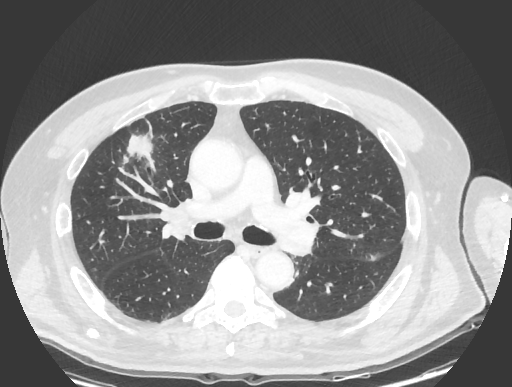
CT of the chest with intravenous contrast, transverse slice, lung window settings.
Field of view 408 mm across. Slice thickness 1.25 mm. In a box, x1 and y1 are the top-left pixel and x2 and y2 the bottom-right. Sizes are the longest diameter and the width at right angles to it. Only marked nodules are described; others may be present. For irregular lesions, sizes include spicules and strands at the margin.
There is a cluster of touching nodules or irregular nodule in the right lung, anterior, measuring about 30 by 25 mm. Location on the image: x1=125 y1=133 x2=153 y2=163.